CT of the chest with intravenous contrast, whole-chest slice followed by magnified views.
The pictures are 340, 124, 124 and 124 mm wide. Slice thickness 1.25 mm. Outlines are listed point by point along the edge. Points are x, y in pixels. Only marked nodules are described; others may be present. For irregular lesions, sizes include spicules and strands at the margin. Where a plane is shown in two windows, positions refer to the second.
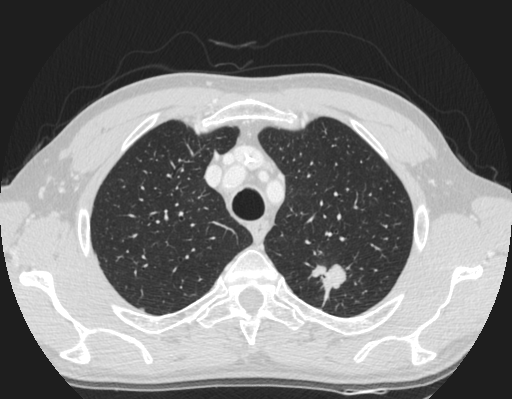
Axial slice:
Irregular solid nodule in the upper zone of the left lung, posteriorly, about 23 x 22 mm. Its edge follows 337,264 333,265 329,272 324,267 318,267 313,271 315,275 325,275 322,277 325,295 334,286 339,286 346,278 342,267.
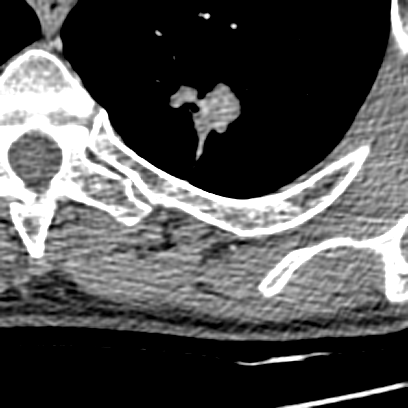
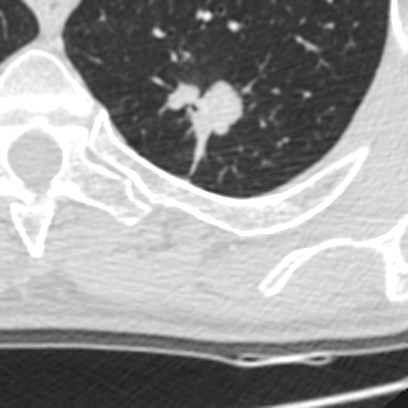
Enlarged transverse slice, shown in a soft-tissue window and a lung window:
About 23 x 22 mm here. It is dense throughout, with no ground-glass part. On the soft-tissue window it remains visible, about 60 HU. Its outline runs through 232,85 219,81 206,98 201,98 194,87 182,87 170,97 175,106 196,105 190,110 197,149 204,147 214,132 227,130 241,116 243,103.
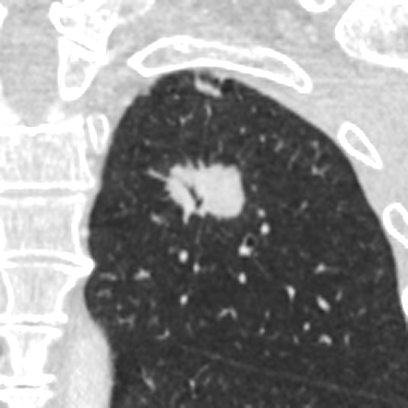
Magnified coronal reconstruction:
It measures about 24 x 18 mm on this plane. Outline: 173,168 170,191 186,209 195,212 200,200 202,205 199,212 218,216 221,213 233,213 243,206 242,183 235,168.
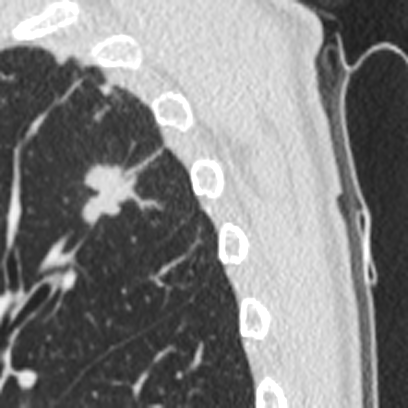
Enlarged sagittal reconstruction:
At this level it is about 20 x 15 mm. Outline: 116,168 89,170 88,182 97,192 96,197 88,198 84,208 84,219 91,223 104,213 112,213 123,200 130,200 137,193 136,182 124,177.
IMPRESSION: Solid nodule in the upper zone of the left lung. It has a volume of about 2.7 mL and a craniocaudal extent of 17 mm.